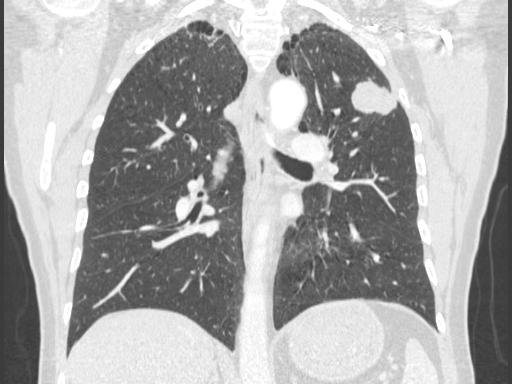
CT of the lungs, contrast-enhanced, coronal reformatted image, lung window.
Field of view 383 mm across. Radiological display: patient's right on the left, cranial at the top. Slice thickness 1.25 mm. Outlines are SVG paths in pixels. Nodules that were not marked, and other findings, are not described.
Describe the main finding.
A solid mass is seen in the left upper lobe; it measures about 35 x 25 mm on this plane.
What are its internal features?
It is of uniform soft-tissue density and hides the vessels within it.
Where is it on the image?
Outline: M352 97L357 108L367 113L375 109L382 114H386L395 106V100L398 99L395 93H388L371 82L357 85Z.